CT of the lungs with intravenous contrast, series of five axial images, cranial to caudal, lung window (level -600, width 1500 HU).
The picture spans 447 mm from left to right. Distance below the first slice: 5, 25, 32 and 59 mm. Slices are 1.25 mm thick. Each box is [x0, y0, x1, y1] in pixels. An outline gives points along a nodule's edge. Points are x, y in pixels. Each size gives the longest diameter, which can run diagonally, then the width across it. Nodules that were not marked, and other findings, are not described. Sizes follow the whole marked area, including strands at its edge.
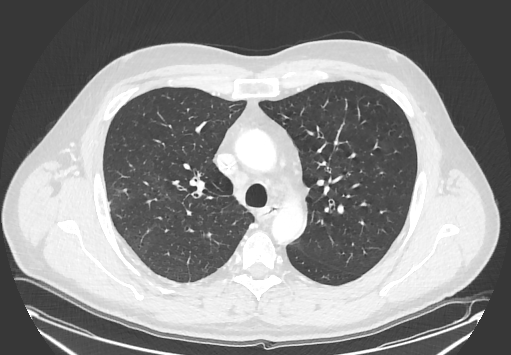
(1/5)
No marked nodule on this slice.
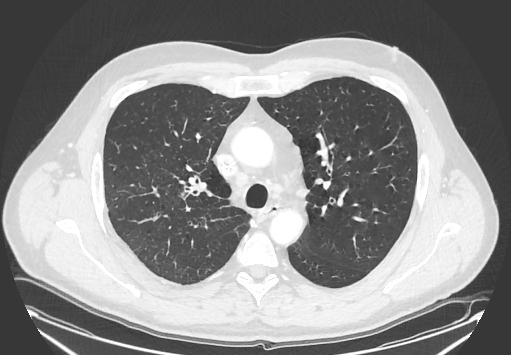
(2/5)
No marked nodule on this slice.
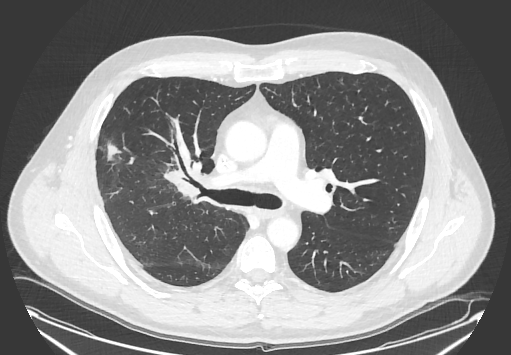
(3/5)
There are three pulmonary lesions on this slice. (1) Solid nodule, 0.9 x 0.8 cm, in the right lung, within [108, 146, 117, 156]. (2) 3.1 x 1.6 cm solid mass in the right lung, outline 168,175 168,178 176,183 179,186 180,190 184,193 189,194 191,197 198,193 196,190 187,185 180,179 185,176 180,170 176,172 173,172. (3) Solid mass, 3.1 x 1.2 cm, in the right lung, outline 185,161 186,167 191,176 200,181 203,185 208,187 210,177 207,176 204,177 203,176 204,175 202,175 197,168 191,169 188,165 188,161.
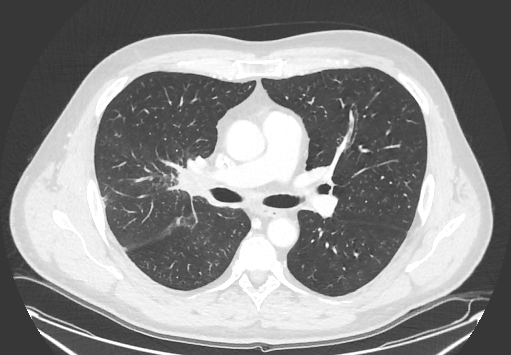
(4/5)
This slice shows a solid mass of about 3.6 x 2.8 cm in the right lung. Location on the image: [176, 170, 217, 200].
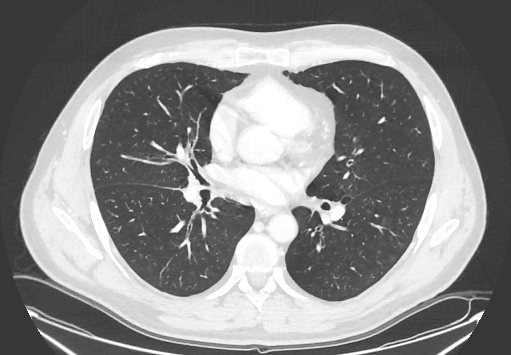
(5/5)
No marked nodule on this slice.
IMPRESSION: Multiple pulmonary lesions in the right lung.